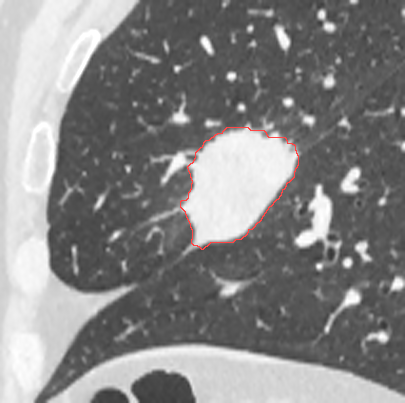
Thoracic CT, enlarged sagittal reconstruction, lung window (level -600, width 1500 HU).
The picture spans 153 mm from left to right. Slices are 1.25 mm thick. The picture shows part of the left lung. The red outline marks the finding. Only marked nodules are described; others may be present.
FINDINGS: This plane shows a solid mass of about 5.3 x 3.5 cm in the left lung. It is dense throughout, with no ground-glass part.
Conclusion: 5.3 cm solid mass in the left lung.